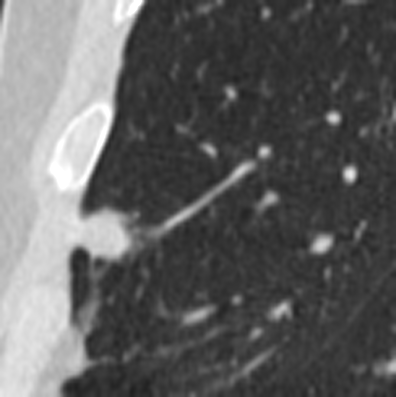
Chest CT, targeted sagittal reformat, lung window settings.
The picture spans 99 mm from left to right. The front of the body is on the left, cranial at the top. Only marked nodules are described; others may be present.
{"findings": "A solid nodule is seen in the lung; it measures about 16 by 14 mm on this plane.", "impression": "Solid nodule in the lung, 16 mm."}